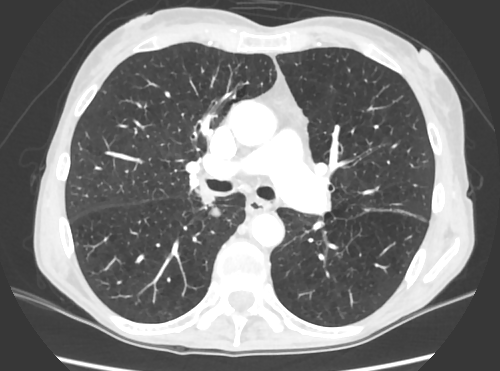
CT of the chest, contrast-enhanced, transverse slice, lung window.
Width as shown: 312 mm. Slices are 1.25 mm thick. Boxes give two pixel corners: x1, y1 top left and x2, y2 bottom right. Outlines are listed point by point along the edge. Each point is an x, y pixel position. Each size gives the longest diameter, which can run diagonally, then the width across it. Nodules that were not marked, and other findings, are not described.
On this image: Two nodules are seen on this slice. (1) Solid lung nodule, 17 by 8 mm, in the right lung, outline 202,179 200,183 200,193 205,204 210,204 214,201 214,197 207,189. (2) Solid lung nodule, 7 mm, in the right lung, within x1=210 y1=207 x2=221 y2=216.
Impression: Multiple pulmonary nodules in the right lung, up to 17 mm here.